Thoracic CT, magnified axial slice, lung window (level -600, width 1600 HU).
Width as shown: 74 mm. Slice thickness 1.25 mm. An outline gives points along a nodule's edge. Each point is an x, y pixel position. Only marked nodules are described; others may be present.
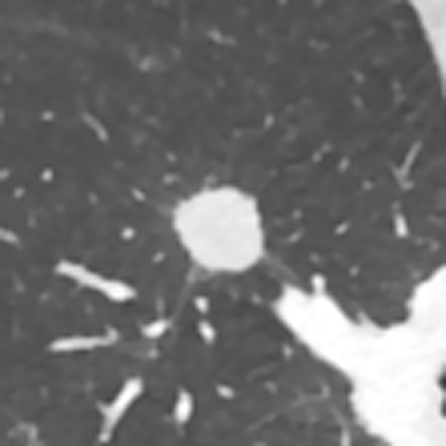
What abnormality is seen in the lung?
A solid nodule is seen in the lung, away from the chest wall; it measures about 16 x 14 mm on this slice.
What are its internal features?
It is of uniform soft-tissue density and hides the vessels within it.
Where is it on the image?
Its outline runs through 207,189 178,213 177,234 205,267 246,272 260,258 260,223 234,189.